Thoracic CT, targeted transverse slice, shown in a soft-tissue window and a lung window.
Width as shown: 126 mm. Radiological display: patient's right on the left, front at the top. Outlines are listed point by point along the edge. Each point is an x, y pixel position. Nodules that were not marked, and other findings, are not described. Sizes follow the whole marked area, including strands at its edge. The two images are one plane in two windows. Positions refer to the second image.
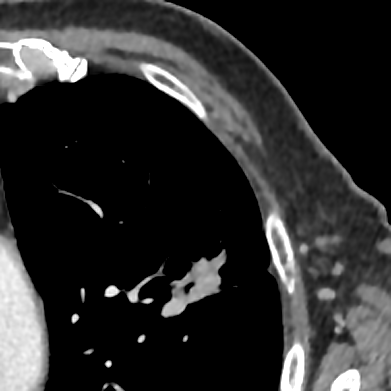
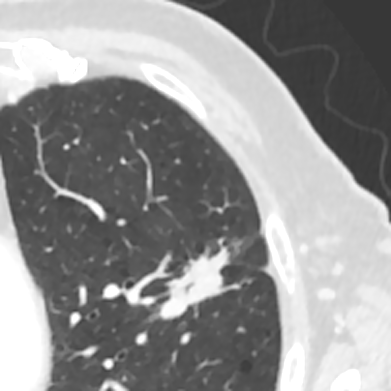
FINDINGS: This slice shows a solid nodule of about 2.9 x 1.4 cm in the lung. On the soft-tissue window it remains visible, about 60 HU. Its edge follows 223,250 210,261 201,258 182,279 171,282 172,297 163,306 163,316 179,314 188,303 220,290 218,269 225,260.
Impression: Solid nodule in the lung, 2.9 cm.